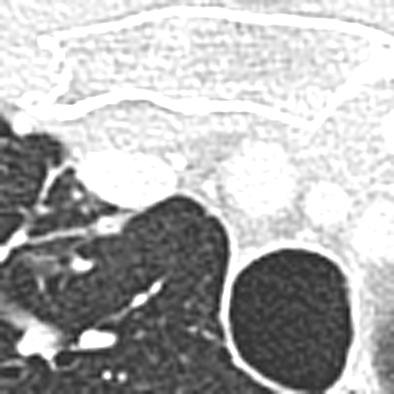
Thoracic CT, magnified axial slice, lung window settings.
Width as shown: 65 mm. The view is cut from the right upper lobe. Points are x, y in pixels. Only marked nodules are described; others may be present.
Lesion in the right upper lobe, against the mediastinum or hilum, about 7 by 4 mm. Position: (114, 224).